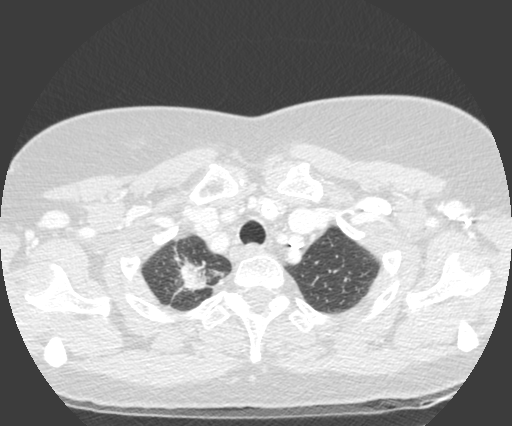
CT of the chest, contrast-enhanced, transverse slice, lung window.
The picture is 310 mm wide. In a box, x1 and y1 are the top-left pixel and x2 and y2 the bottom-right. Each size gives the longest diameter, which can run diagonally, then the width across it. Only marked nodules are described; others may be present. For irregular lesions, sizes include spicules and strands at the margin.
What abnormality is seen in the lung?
Solid lung mass in the right upper lobe, about 1.8 x 1.5 cm.
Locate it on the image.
Location on the image: x1=181 y1=263 x2=205 y2=289.